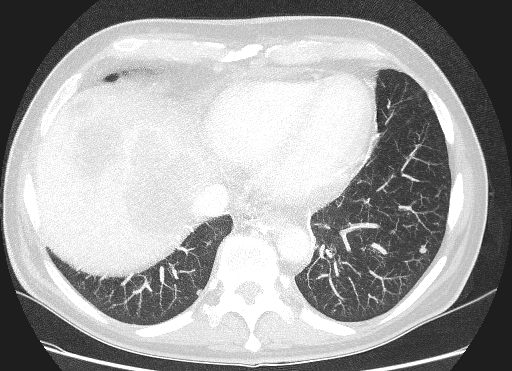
Chest CT, axial MIP over 11 mm, lung window.
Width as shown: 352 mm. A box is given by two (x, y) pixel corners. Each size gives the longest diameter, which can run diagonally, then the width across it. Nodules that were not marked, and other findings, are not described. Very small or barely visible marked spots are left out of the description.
FINDINGS: There is a solid lung nodule in the left lower lobe, measuring about 6 mm. Location on the image: (419, 246)-(427, 254).
Conclusion: Left lower lobe: solid lung nodule, 6 mm.